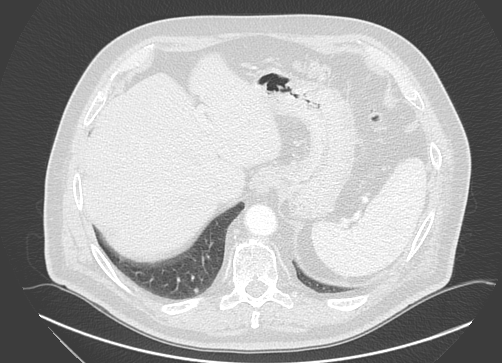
Thoracic CT with intravenous contrast, transverse slice, lung window.
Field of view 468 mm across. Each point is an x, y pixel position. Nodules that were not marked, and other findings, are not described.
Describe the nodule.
This slice shows a nodule of about 5 mm in the basal zone of the right lung, posterior.
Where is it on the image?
Location on the image: (197, 290).